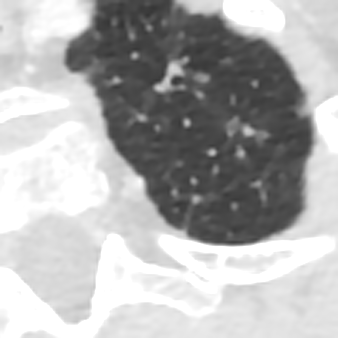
Thoracic CT, three magnified axial slices from top to bottom, lung window (level -500, width 1500 HU).
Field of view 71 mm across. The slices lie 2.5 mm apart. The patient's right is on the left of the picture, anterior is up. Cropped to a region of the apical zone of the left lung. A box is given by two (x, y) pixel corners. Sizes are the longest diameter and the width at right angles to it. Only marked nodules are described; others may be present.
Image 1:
This slice shows at least four nodules. (1) Irregular nodule or cluster of touching nodules, 10 by 4 mm, in the left lung, subpleural, within (154, 60)-(188, 93). (2) 3 mm pulmonary nodule in the left lung, within (196, 74)-(209, 81). (3) Irregular nodule or cluster of touching nodules, 9 by 4 mm, in the left apical zone, within (230, 119)-(269, 141). (4) Pulmonary nodule, 4 mm, in the left lung, against the costal pleura, within (298, 102)-(311, 121).
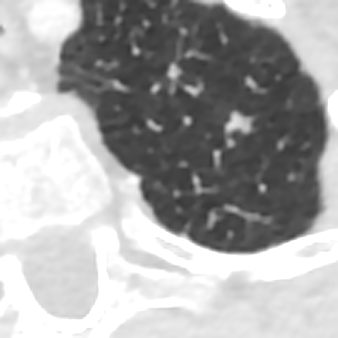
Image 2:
This slice shows two pulmonary nodules. (1) 3 mm subsolid pulmonary nodule in the left lung, within (168, 66)-(182, 80). (2) 7 mm pulmonary nodule in the apical zone of the left lung, within (226, 111)-(253, 134).
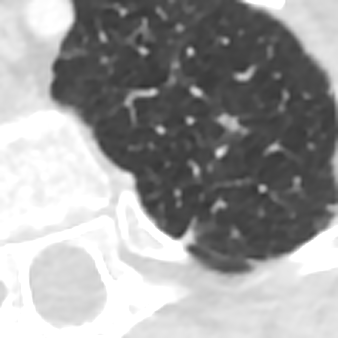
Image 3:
Pulmonary nodule in the apical zone of the left lung, about 5 by 3 mm. It is larger on the slices above. Position: (219, 114)-(238, 132).
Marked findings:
Multiple pulmonary nodules in the left lung.